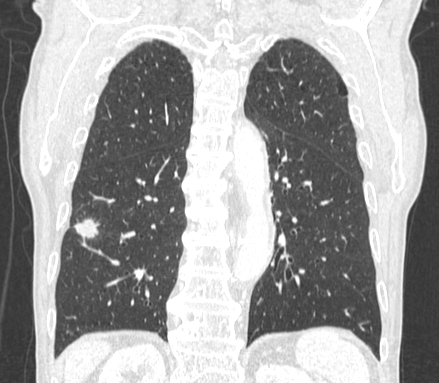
Chest CT with intravenous contrast, coronal reformatted image, lung window (level -600, width 1500 HU).
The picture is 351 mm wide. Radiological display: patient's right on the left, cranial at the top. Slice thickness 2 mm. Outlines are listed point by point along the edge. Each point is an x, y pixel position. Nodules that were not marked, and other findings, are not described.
Description: This plane shows a solid nodule of about 20 by 16 mm in the right lung. It is of uniform soft-tissue density and hides the vessels within it. Its edge follows 75,226 76,231 82,237 93,237 98,233 97,225 93,220 88,218 83,220 81,223 77,224.